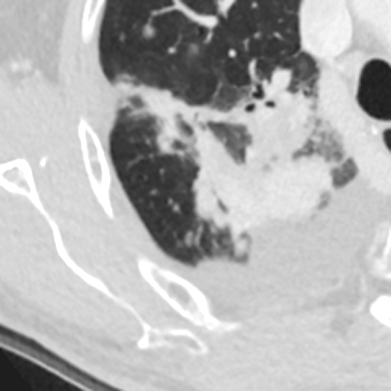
CT of the lungs, targeted transverse slice, lung window.
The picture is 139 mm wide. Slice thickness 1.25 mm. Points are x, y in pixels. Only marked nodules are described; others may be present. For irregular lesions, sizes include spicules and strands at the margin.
At least two lesions are seen on this slice. (1) 5 mm nodule, surrounded by aerated lung, at (149, 32). (2) 84 x 61 mm irregular mass or group of merging nodules, against the mediastinum or hilum, at (249, 173).